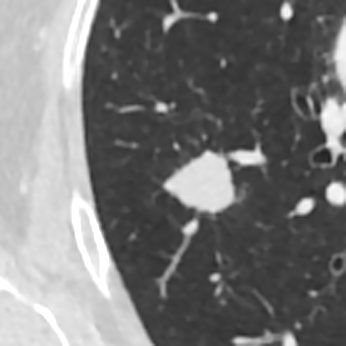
Thoracic CT, targeted axial slice, lung window.
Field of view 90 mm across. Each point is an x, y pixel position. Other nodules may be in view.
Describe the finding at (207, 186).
Solid nodule in the lung, away from the chest wall, about 1.9 x 1.7 cm. It is of uniform soft-tissue density and hides the vessels within it.